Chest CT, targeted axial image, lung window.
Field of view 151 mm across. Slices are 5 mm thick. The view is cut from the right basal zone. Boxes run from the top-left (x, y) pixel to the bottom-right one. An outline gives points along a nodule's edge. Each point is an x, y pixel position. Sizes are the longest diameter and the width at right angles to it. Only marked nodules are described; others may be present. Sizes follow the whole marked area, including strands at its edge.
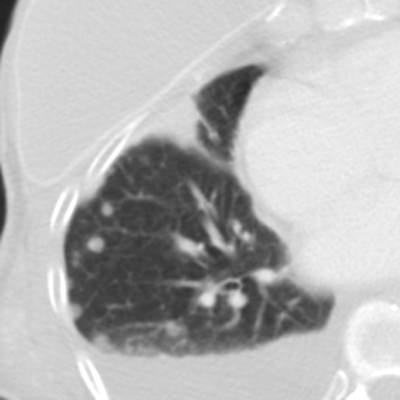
This slice shows at least eight lesions. (1) 5 mm lung nodule in the right lung, against the costal pleura, within (66, 277) to (76, 291). (2) 8 by 4 mm lung nodule in the right lung, within (70, 250) to (80, 269). (3) Lung nodule, 8 by 5 mm, in the right lung, abutting the pleura, outline 68,303 76,323 82,310 78,305. (4) 8 mm lung nodule in the right lung, outline 96,233 88,237 84,245 88,250 100,252 104,247 104,240. (5) 14 by 6 mm irregular nodule or cluster of touching nodules in the right lung, against the costal pleura, within (92, 332) to (127, 349). (6) 9 by 6 mm lung nodule in the right lung, subpleural, within (103, 197) to (116, 219). (7) 43 by 25 mm irregular mass or group of merging nodules in the basal zone of the right lung, outline 215,132 193,99 182,99 127,145 109,173 116,173 119,161 128,152 149,146 169,146 208,159 197,122 201,119 213,138. (8) Lung nodule, 9 by 7 mm, in the right lung, peripheral, outline 167,318 165,329 172,336 171,338 182,335 184,330 170,317.